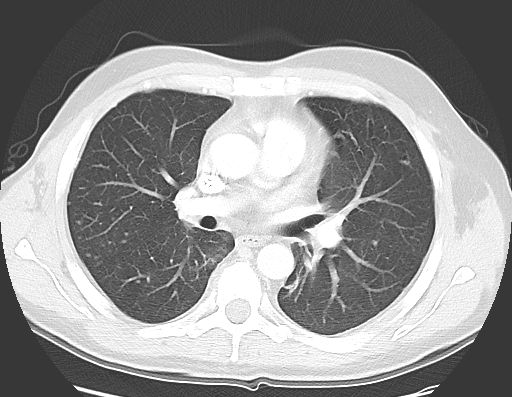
CT of the lungs with intravenous contrast, series of seven axial images, cranial to caudal, lung window settings.
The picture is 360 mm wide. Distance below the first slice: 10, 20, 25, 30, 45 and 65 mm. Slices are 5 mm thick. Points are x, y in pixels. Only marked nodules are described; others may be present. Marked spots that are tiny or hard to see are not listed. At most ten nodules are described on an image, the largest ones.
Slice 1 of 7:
There are ten pulmonary nodules on this slice. (1) Lung nodule, 3 mm, in the right mid zone, abutting the pleura, at (69, 202). (2) 3 mm lung nodule in the right mid zone, at (78, 222). (3) 4 mm lung nodule in the mid zone of the right lung, subpleural, at (79, 237). (4) Lung nodule, 5 x 3 mm, in the right mid zone, peripheral, at (88, 255). (5) 4 x 2 mm lung nodule in the mid zone of the right lung, posterior, at (96, 257). (6) Lung nodule, 4 mm, in the right mid lung, surrounded by aerated lung, at (124, 241). (7) 3 mm lung nodule in the right mid zone, away from the chest wall, at (126, 233). (8) 3 mm lung nodule in the right mid lung, posterior, away from the chest wall, at (138, 281). (9) Lung nodule, 4 mm, in the left mid lung, surrounded by aerated lung, at (375, 243). (10) 5 x 3 mm lung nodule in the left mid lung, anteriorly, peripheral, at (404, 162).
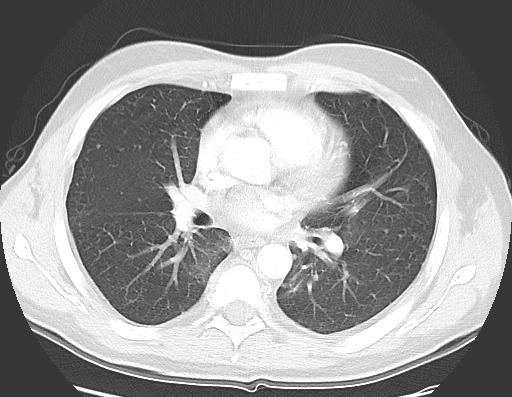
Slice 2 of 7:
Four nodules are seen on this slice. (1) 4 mm lung nodule in the right mid zone, anteriorly, close to the pleura, at (98, 145). (2) Lung nodule, 3 mm, in the right mid lung, surrounded by aerated lung, at (121, 193). (3) 3 mm lung nodule in the mid zone of the right lung, surrounded by aerated lung, at (139, 199). (4) Lung nodule, 5 mm, in the left mid lung, against the mediastinum or hilum, at (295, 257).
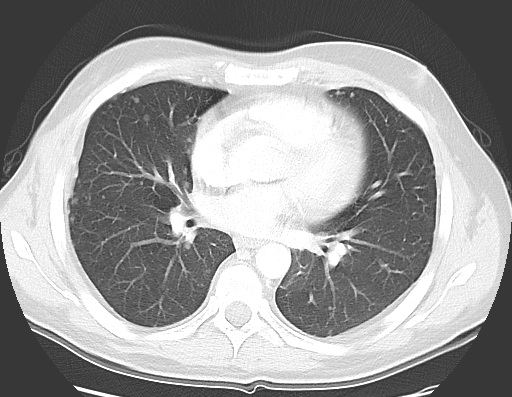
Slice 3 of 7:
This slice shows many nodules. (1) Lung nodule, 5 mm, in the right mid lung, in contact with the chest wall pleura, at (73, 219). (2) 6 x 4 mm lung nodule in the right mid zone, at (75, 201). (3) 4 mm lung nodule in the mid zone of the right lung, anterior, peripheral, at (136, 100). (4) Lung nodule, 7 x 5 mm, in the right mid lung, anterior, surrounded by aerated lung, at (147, 118). (5) 6 x 4 mm lung nodule in the mid zone of the right lung, at (187, 185). (6) Lung nodule, 5 mm, in the right mid zone, against the mediastinum or hilum, at (188, 247). (7) 6 x 2 mm lung nodule in the right mid lung, abutting the mediastinal or hilar structures, at (188, 151). (8) 5 mm lung nodule in the mid zone of the right lung, anterior, against the mediastinum or hilum, at (188, 139). (9) 6 mm irregular nodule or cluster of touching nodules in the mid zone of the left lung, anterior, in contact with the chest wall pleura, at (337, 92). (10) 5 x 3 mm lung nodule in the left mid zone, anteriorly, peripheral, at (353, 94).
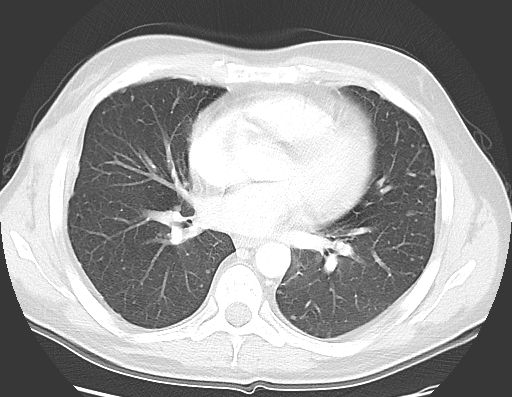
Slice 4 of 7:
This slice shows many nodules. (1) 5 x 3 mm lung nodule in the right lung, anteriorly, in contact with the chest wall pleura, at (123, 90). (2) 3 mm lung nodule in the right lung, anteriorly, in contact with the chest wall pleura, at (195, 82). (3) 3 mm lung nodule in the right lung, posterior, at (201, 286). (4) 4 mm lung nodule in the right lung, posteriorly, at (207, 270). (5) Lung nodule, 3 mm, in the right lung, posterior, at (213, 269). (6) 4 mm lung nodule in the left lung, posteriorly, at (278, 292). (7) Lung nodule, 5 x 3 mm, in the left lung, posterior, subpleural, at (292, 317). (8) 4 mm lung nodule in the left lung, close to the pleura, at (413, 259). (9) 4 x 2 mm lung nodule in the left lung, anterior, subpleural, at (423, 145). (10) 4 mm lung nodule in the left lung, abutting the pleura, at (431, 172).
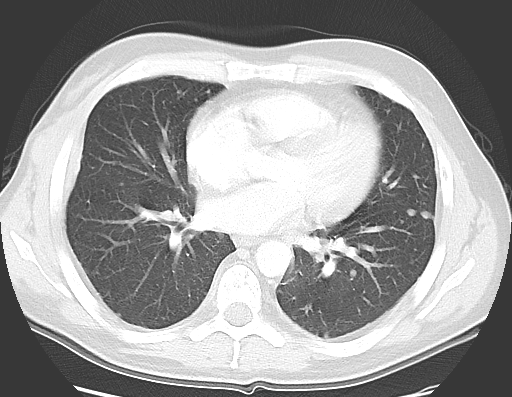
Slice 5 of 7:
This slice shows eight pulmonary nodules. (1) Lung nodule, 3 mm, in the right lung, away from the chest wall, at (122, 184). (2) 4 mm lung nodule in the right lung, anterior, subpleural, at (179, 92). (3) Lung nodule, 3 mm, in the right lung, anterior, at (197, 101). (4) Lung nodule, 3 mm, in the right lung, anteriorly, at (209, 91). (5) 5 mm lung nodule in the left lung, posteriorly, away from the chest wall, at (353, 273). (6) Lung nodule, 4 mm, in the left lung, away from the chest wall, at (402, 222). (7) 6 mm lung nodule in the left lung, at (411, 213). (8) 11 x 5 mm lung nodule in the left lung, against the costal pleura, at (426, 215).
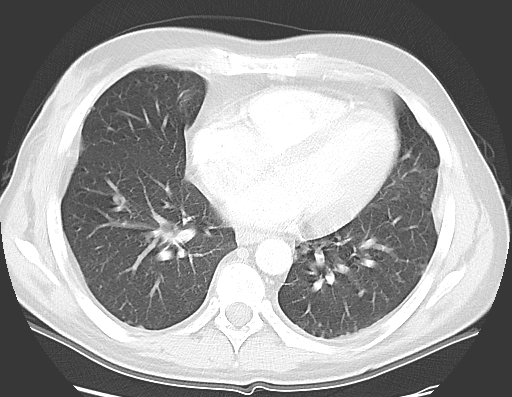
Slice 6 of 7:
This slice shows two pulmonary nodules. (1) 7 mm lung nodule in the lower zone of the right lung, away from the chest wall, at (117, 199). (2) Lung nodule, 4 mm, in the left lower lung, posterior, close to the pleura, at (320, 325).
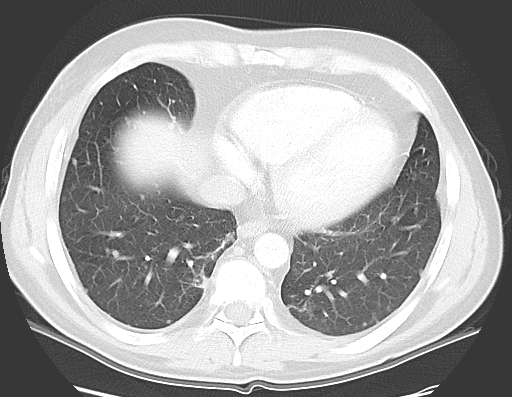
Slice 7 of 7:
There are five pulmonary nodules on this slice. (1) Lung nodule, 5 mm, in the right lower zone, at (74, 161). (2) 7 x 4 mm lung nodule in the right lower lung, posterior, away from the chest wall, at (115, 253). (3) 5 x 3 mm lung nodule in the right lower zone, at (142, 197). (4) Lung nodule, 4 mm, in the right lower lung, posterior, at (169, 322). (5) Lung nodule, 3 mm, in the left lower lung, posteriorly, at (364, 324).
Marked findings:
Multiple pulmonary nodules in both lungs.